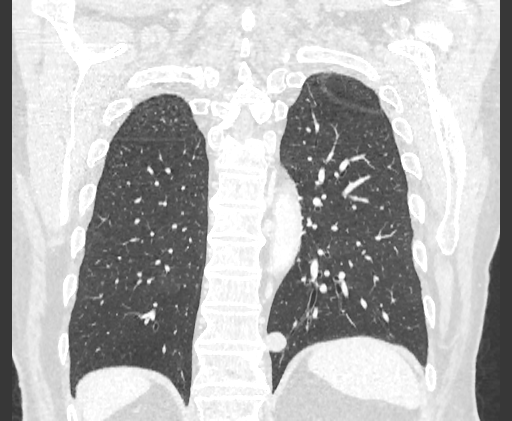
CT of the chest with intravenous contrast, coronal reformat, lung window settings.
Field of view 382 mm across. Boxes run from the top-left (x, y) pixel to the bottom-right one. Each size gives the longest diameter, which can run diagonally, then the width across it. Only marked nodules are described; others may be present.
{"findings": "There is a round solid nodule in the left basal zone, measuring about 1.7 x 1.6 cm.", "appearance": "It is dense throughout, with no ground-glass part.", "position": "(267, 332) to (286, 351).", "impression": "Solid nodule in the basal zone of the left lung, 1.7 cm."}